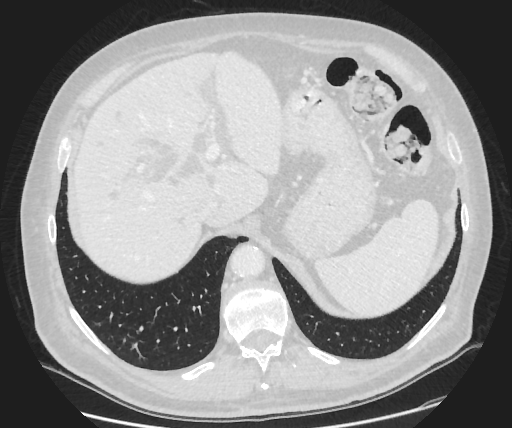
CT of the lungs, contrast-enhanced, axial image, lung window settings.
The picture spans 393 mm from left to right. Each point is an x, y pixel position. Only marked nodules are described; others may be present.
There is a nodule in the right lower lung, posteriorly, measuring about 6 by 4 mm. It lies at (136, 345).